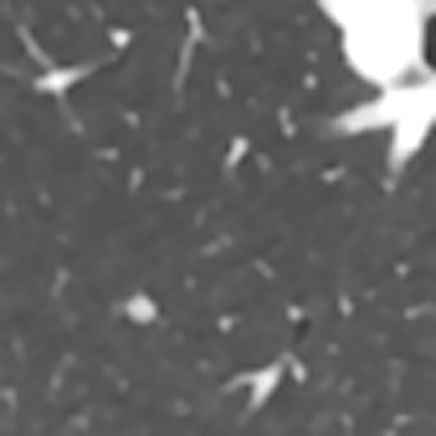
Chest CT, transverse slice, magnified, lung window.
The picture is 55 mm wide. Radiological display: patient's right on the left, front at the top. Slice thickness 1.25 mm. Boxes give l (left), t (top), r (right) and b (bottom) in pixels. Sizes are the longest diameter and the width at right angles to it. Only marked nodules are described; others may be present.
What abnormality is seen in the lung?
A nodule is seen in the lung; it measures about 4 mm on this slice.
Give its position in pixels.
It lies within l=128, t=298, r=158, b=327.